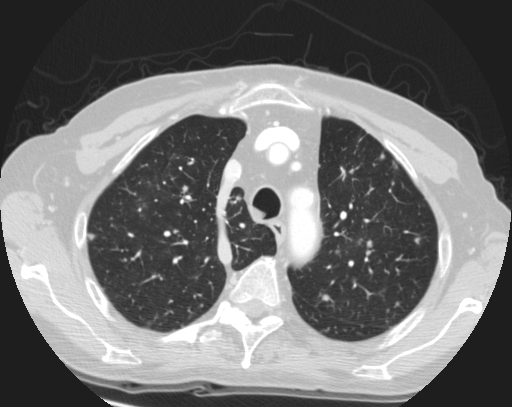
Chest CT, axial slice at the level of the upper lung zones, lung window.
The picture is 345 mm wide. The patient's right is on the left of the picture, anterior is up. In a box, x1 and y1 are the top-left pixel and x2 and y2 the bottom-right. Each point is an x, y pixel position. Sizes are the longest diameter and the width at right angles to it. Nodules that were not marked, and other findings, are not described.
FINDINGS: There are five pulmonary nodules on this slice. (1) Nodule, 6 mm, in the upper zone of the right lung, in contact with the chest wall pleura, within x1=87 y1=233 x2=94 y2=240. (2) 5 mm nodule in the right upper zone, away from the chest wall, within x1=182 y1=186 x2=188 y2=192. (3) Nodule, 5 mm, in the left upper lung, posterior, within x1=322 y1=295 x2=328 y2=301. (4) 3 mm nodule in the upper zone of the left lung, anteriorly, at (382, 156). (5) 4 mm nodule in the left upper zone, at (417, 241).
Summary: Five pulmonary nodules in both lungs, the largest 6 mm on this slice.